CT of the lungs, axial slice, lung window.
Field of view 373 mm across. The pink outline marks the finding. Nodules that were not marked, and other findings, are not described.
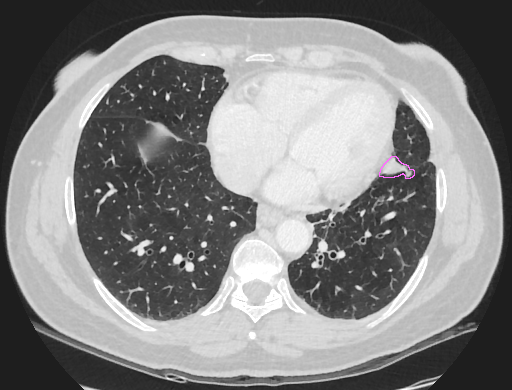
Findings: Solid nodule in the left lower lung, about 24 by 16 mm.